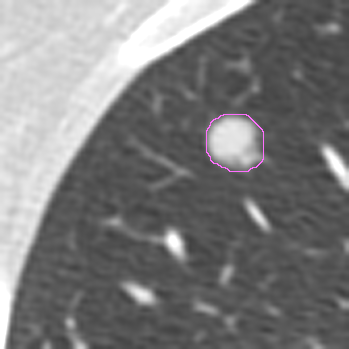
CT of the chest, enlarged transverse slice, lung window.
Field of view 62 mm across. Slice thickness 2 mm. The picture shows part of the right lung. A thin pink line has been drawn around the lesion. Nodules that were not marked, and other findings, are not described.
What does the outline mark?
This slice shows a solid pulmonary nodule of about 11 by 10 mm in the right lung.